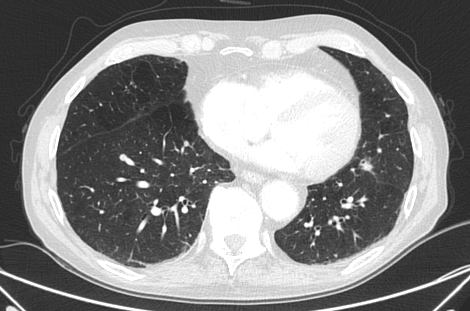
CT of the chest, transverse slice at the level of the lower lung zones, lung window settings.
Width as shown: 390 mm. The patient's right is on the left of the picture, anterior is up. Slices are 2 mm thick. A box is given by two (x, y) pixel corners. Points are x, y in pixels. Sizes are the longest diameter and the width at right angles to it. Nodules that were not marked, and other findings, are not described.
{"findings": "This slice shows three pulmonary nodules. (1) 6 mm lung nodule in the lower zone of the right lung, within (120, 155)-(126, 162). (2) 4 mm lung nodule in the lower zone of the right lung, surrounded by aerated lung, at (186, 143). (3) Solid lung nodule, 9 by 7 mm, in the left lower zone, surrounded by aerated lung, within (362, 163)-(372, 170).", "impression": "Three pulmonary nodules in both lungs, the largest 9 mm on this slice."}